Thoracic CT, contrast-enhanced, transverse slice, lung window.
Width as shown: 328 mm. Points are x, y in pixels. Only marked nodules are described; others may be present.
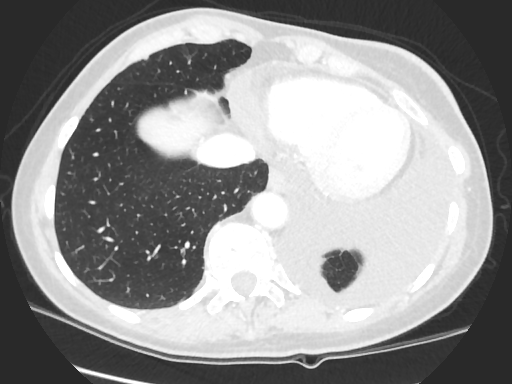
This slice shows a pulmonary nodule of about 4 x 2 mm in the right basal zone, anteriorly. It is larger on the slices below. Location on the image: (147, 58).